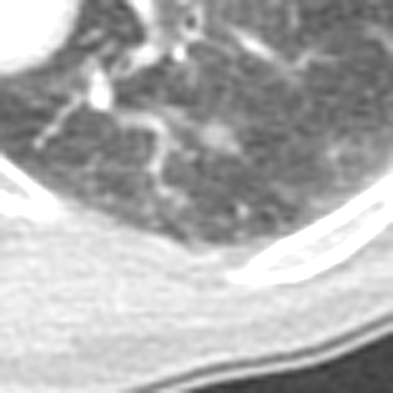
CT of the chest, series of four enlarged axial images, cranial to caudal, lung window.
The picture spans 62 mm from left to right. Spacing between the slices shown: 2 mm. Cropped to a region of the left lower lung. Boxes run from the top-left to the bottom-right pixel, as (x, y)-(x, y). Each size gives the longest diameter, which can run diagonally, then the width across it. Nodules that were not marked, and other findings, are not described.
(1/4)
Solid lung nodule in the lower zone of the left lung, about 6 mm. Location on the image: (202, 121)-(236, 153).
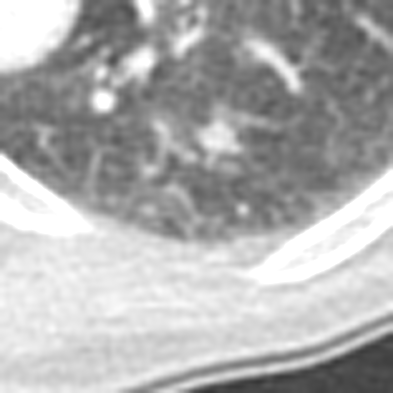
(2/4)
There is a solid lung nodule in the left lower lung, measuring about 6 mm. It is of uniform soft-tissue density and hides the vessels within it. It lies within (202, 121)-(241, 155).
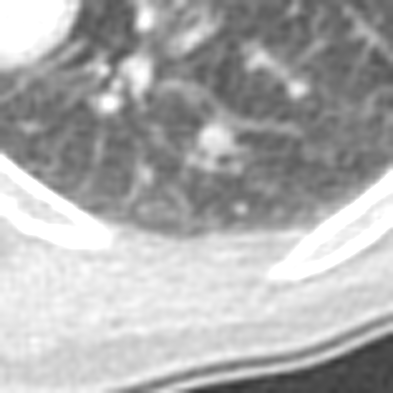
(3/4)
Solid lung nodule in the lower zone of the left lung, about 6 mm. Position: (202, 126)-(239, 160).
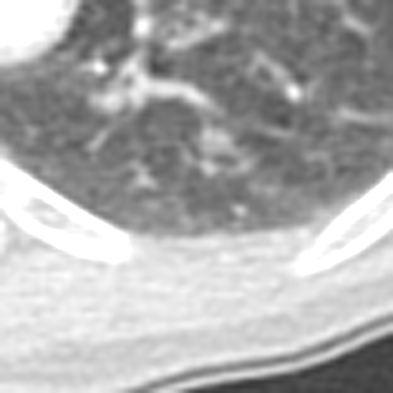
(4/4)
A solid lung nodule is seen in the lower zone of the left lung; it measures about 5 mm on this slice. Location on the image: (202, 131)-(231, 155).
Impression: Solid lung nodule in the left lower zone, up to 6 mm on these images.